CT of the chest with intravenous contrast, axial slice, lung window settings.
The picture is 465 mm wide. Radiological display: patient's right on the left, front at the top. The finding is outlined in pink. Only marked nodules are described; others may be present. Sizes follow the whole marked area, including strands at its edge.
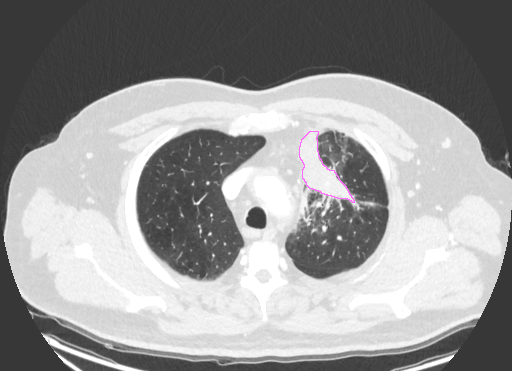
Solid lesion in the left upper zone, about 7.4 x 3.3 cm.